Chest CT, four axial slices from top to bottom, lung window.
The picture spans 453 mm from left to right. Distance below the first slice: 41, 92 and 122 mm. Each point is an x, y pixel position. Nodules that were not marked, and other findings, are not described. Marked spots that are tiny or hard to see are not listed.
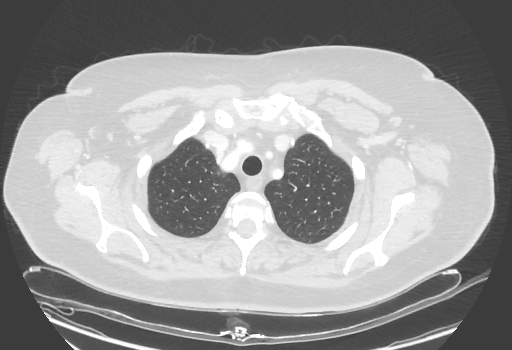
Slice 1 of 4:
There is a nodule in the right upper lobe, measuring about 3 mm. It is larger on the slices below. Position: (173, 190).
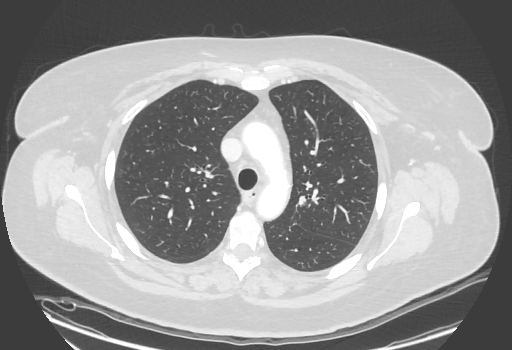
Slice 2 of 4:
This slice shows a solid lesion of about 6 mm in the left upper lobe. It lies at (301, 203).
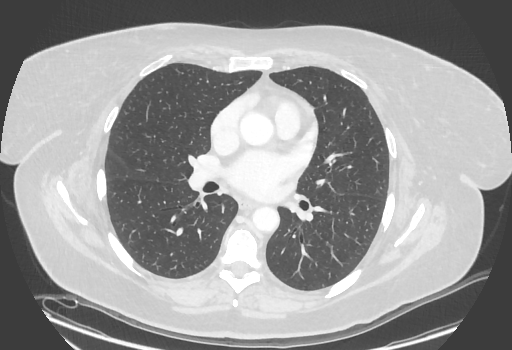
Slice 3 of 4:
A nodule is seen in the right mid zone, away from the chest wall; it measures about 3 mm on this slice. It lies at (127, 177).
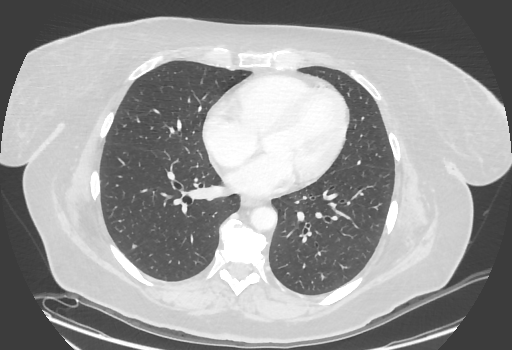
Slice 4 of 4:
There is a nodule in the right lung, posteriorly, peripheral, measuring about 6 x 4 mm. Distance to the pleura is about 8 mm. Location on the image: (134, 246).
Summary: Multiple pulmonary nodules in both lungs.